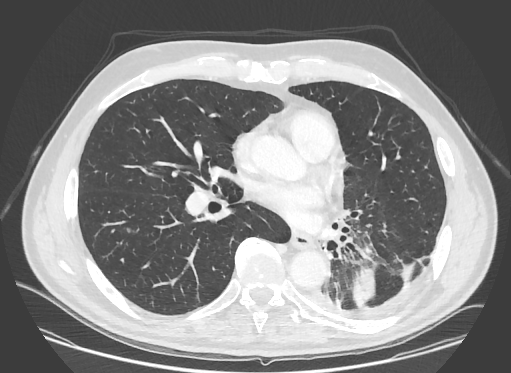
CT of the chest with intravenous contrast, series of six axial images, cranial to caudal, lung window (level -600, width 1600 HU).
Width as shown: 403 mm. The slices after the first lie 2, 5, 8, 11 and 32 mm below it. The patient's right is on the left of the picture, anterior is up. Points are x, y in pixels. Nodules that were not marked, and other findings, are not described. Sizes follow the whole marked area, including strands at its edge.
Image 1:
This slice shows a solid pulmonary nodule of about 5 mm in the right mid lung. This slice passes near its upper edge. Location on the image: (128, 229).
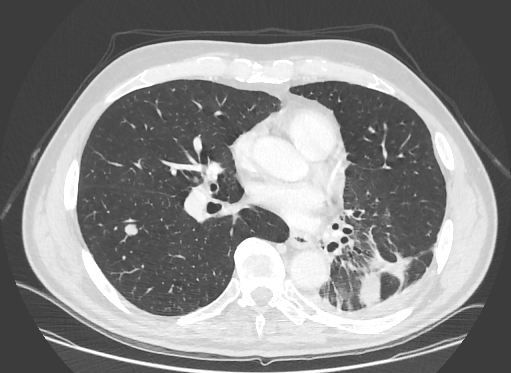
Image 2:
This slice shows a solid pulmonary nodule of about 11 x 10 mm in the right mid lung, away from the chest wall. Position: (131, 230).
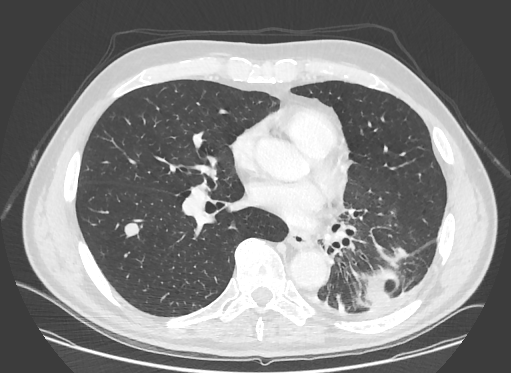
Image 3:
A solid pulmonary nodule is seen in the mid zone of the right lung, away from the chest wall; it measures about 11 x 10 mm on this slice. It lies at (131, 230).
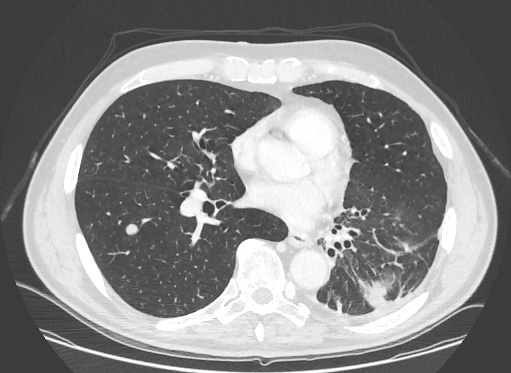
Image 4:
Solid pulmonary nodule in the right mid zone, about 8 mm. It lies at (132, 229).
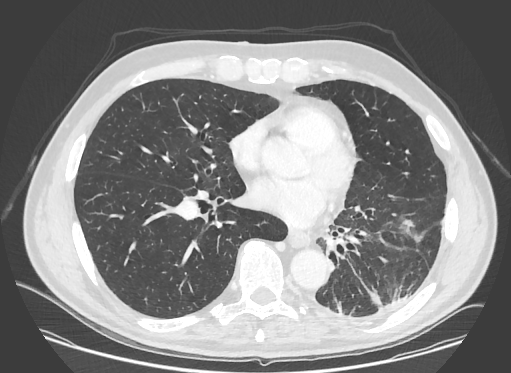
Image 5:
No marked nodule on this slice.
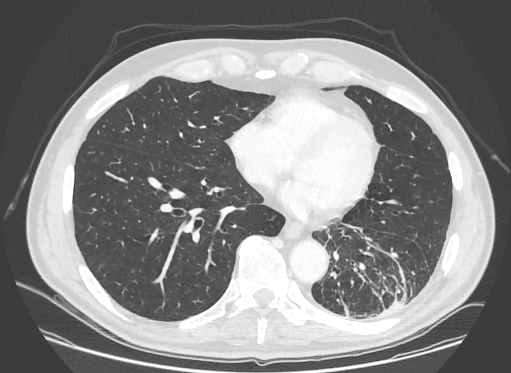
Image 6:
This slice shows a solid lesion of about 16 x 7 mm in the left lower lobe, posteriorly. This slice passes near its upper edge. Location on the image: (397, 304).
Impression: These slices show two nodules, one in each lung.